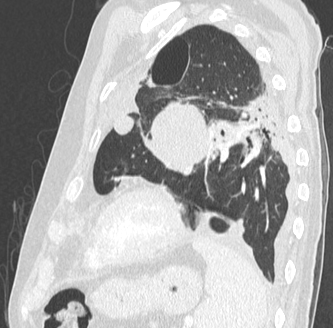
CT of the chest, sagittal reconstruction, lung window (level -600, width 1600 HU).
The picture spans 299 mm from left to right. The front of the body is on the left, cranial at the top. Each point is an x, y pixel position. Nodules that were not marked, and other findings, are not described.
Description: Solid nodule in the lung, anterior, about 17 by 16 mm. Position: (123, 125).